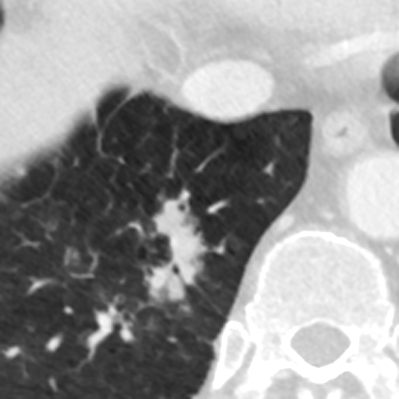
CT of the chest, series of seven enlarged axial images, cranial to caudal, lung window (level -450, width 1500 HU).
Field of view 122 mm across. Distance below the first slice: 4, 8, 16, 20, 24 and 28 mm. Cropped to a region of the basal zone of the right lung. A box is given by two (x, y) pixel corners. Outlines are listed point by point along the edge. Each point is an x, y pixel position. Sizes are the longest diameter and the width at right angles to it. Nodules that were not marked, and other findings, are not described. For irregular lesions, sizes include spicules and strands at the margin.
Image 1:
Solid mass in the right basal zone, about 26 by 11 mm. It is larger on the slices below. Its outline runs through (171, 201) (166, 204) (166, 212) (158, 218) (157, 226) (170, 235) (175, 262) (179, 264) (183, 278) (189, 282) (193, 272) (189, 259) (197, 249) (197, 240) (180, 224) (182, 216).
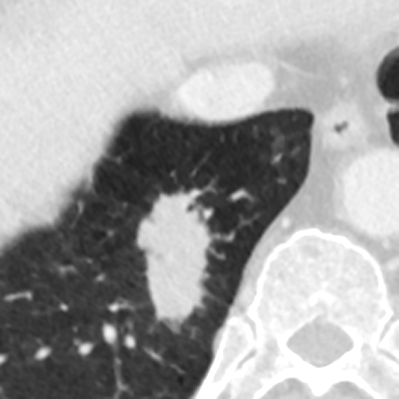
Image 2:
There is a solid mass in the right basal lung, measuring about 40 by 23 mm. Its bounding box is (138, 192)-(208, 316).
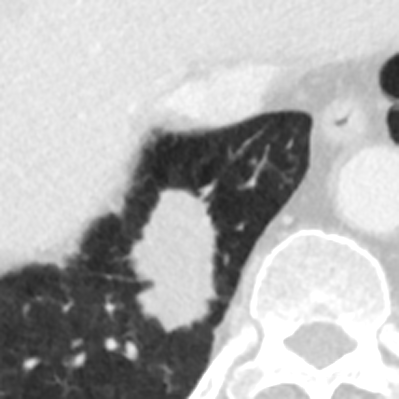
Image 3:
There is a solid mass in the basal zone of the right lung, measuring about 42 by 26 mm. Location on the image: (134, 192)-(213, 328).
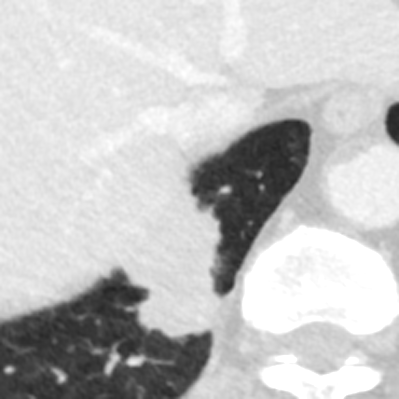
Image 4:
A solid mass is seen in the right basal zone; it measures about 44 by 30 mm on this slice. Position: (127, 192)-(219, 335).
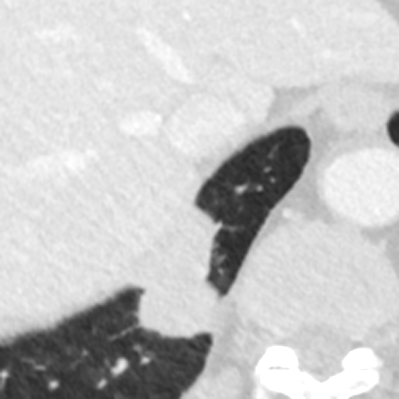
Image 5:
Solid mass in the right basal zone, about 38 by 26 mm. It lies within (132, 209)-(215, 333).
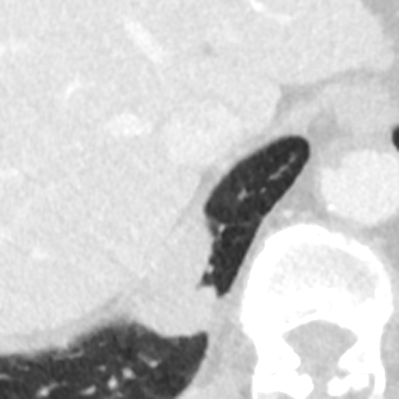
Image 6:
This slice shows a solid mass of about 37 by 27 mm in the basal zone of the right lung. It lies within (127, 219)-(215, 333).
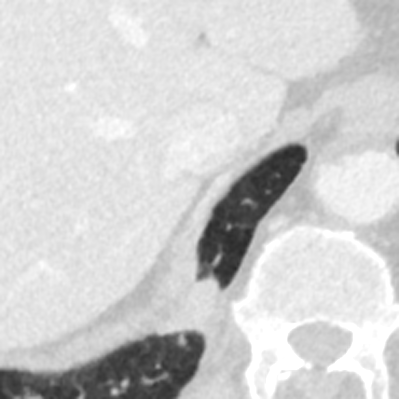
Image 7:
There is a solid mass in the basal zone of the right lung, measuring about 22 by 11 mm. It is larger on the slices above. It lies within (162, 280)-(217, 329).
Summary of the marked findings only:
Solid mass in the right basal zone, up to 44 mm on these images.